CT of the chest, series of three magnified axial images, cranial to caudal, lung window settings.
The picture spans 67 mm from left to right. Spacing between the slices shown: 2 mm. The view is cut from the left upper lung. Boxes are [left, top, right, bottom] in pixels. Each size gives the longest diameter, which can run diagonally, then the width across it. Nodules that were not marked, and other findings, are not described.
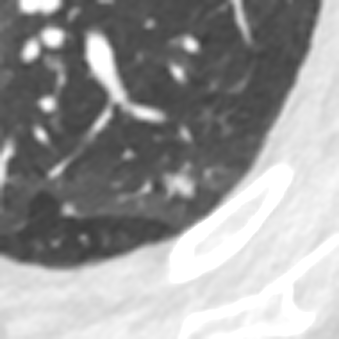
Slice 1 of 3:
Solid pulmonary nodule in the left upper lung, about 0.5 x 0.3 cm. This slice passes near its upper edge. Position: [176, 176, 195, 195].
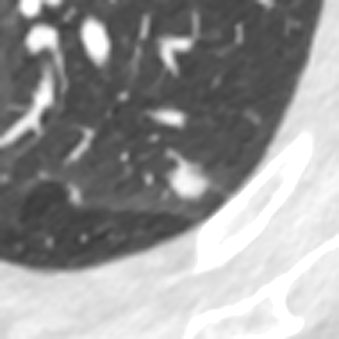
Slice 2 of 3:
There is a solid pulmonary nodule in the left upper zone, subpleural, measuring about 0.7 x 0.6 cm. It is of uniform soft-tissue density and hides the vessels within it. It lies within [175, 164, 208, 195].
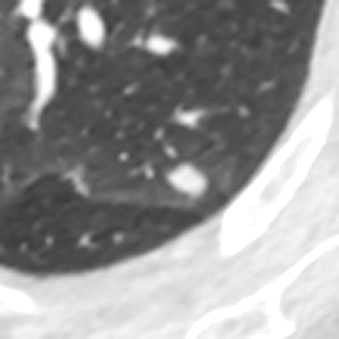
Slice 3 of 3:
There is a solid pulmonary nodule in the left upper lung, measuring about 0.6 x 0.4 cm. Its bounding box is [175, 169, 202, 188].
Summary: Solid pulmonary nodule in the upper zone of the left lung. It measures 0.7 x 0.6 cm on its widest slice and 6 mm from top to bottom, volume about 130 mm³.